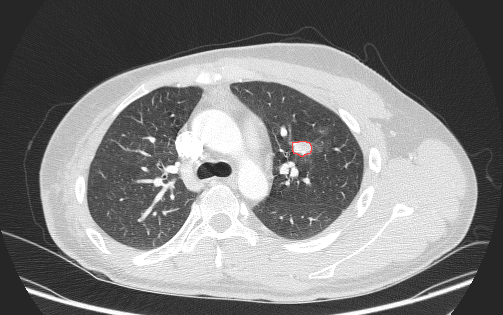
Thoracic CT, transverse slice, lung window (level -500, width 1500 HU).
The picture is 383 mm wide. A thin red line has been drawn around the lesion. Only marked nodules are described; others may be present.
On this image: This slice shows a solid pulmonary nodule of about 14 by 11 mm in the left lung.